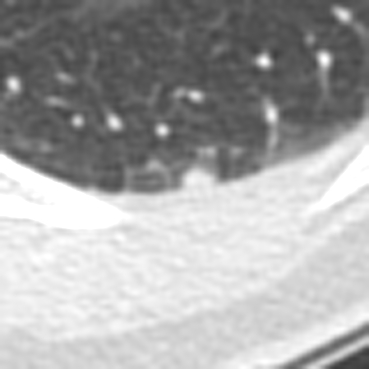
CT of the chest, targeted transverse slice, lung window.
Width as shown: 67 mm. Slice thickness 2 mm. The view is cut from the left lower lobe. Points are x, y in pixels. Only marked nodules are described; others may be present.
FINDINGS: Solid lung nodule in the left lower lobe, against the costal pleura, about 0.6 x 0.4 cm. Location on the image: (197, 179).